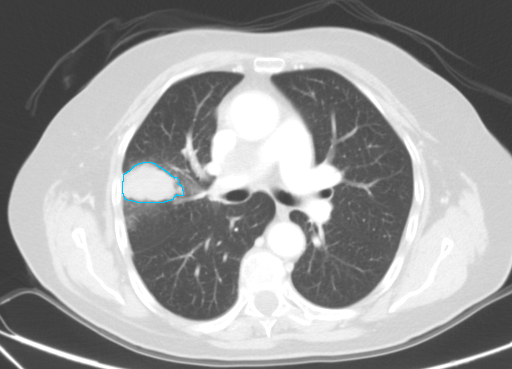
Chest CT, transverse slice through the mid lungs, lung window.
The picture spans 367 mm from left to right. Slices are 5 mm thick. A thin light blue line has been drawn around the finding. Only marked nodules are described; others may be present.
- Findings: There is a solid lung mass in the right mid lung, in contact with the chest wall pleura, measuring about 44 by 30 mm.
- Impression: Solid lung mass in the right mid lung, 44 mm.